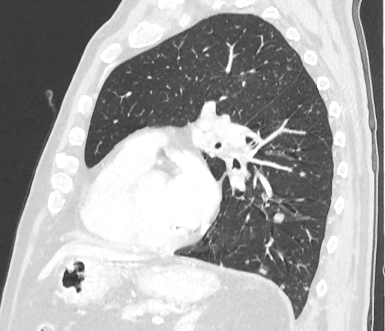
Thoracic CT, sagittal reformatted image, lung window.
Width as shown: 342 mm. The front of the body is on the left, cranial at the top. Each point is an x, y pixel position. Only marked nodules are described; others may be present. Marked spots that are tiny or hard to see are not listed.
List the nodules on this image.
This plane shows at least five nodules. (1) 0.5 x 0.4 cm nodule in the lower lung, at (248, 260). (2) Nodule, 0.5 x 0.4 cm, in the lower lung, at (262, 270). (3) 1.0 x 0.8 cm solid nodule in the lower lobe, posterior, at (279, 216). (4) Nodule, 0.4 x 0.4 cm, in the lower zone, at (283, 286). (5) 0.6 x 0.6 cm nodule, posteriorly, at (303, 174).